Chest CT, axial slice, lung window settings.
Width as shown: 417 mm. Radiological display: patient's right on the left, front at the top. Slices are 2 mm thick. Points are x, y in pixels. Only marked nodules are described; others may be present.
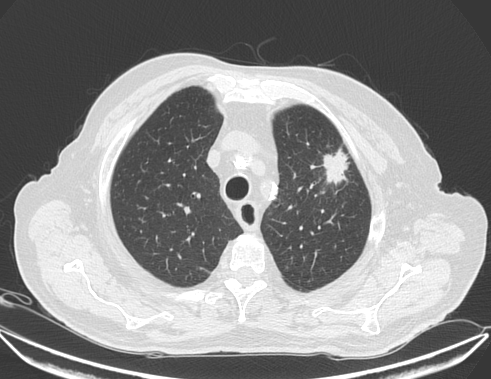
Findings: Solid mass in the left upper zone, abutting the pleura, about 3.5 x 2.3 cm. It is dense throughout, with no ground-glass part. Location on the image: (335, 165).
Summary: Solid mass in the left upper zone, 3.5 cm. A lung mass over 3 cm is treated as cancer until proven otherwise and usually needs PET/CT and tissue sampling.